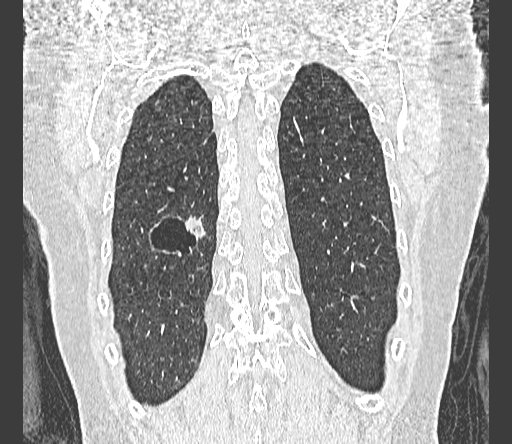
Chest CT, coronal reformat, lung window.
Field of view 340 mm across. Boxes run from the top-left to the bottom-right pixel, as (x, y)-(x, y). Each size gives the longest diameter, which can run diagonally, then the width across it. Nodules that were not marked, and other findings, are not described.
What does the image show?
This plane shows a solid nodule of about 15 x 11 mm in the right lung.
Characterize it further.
It is of uniform soft-tissue density and hides the vessels within it.
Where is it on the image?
Location on the image: (185, 218)-(204, 236).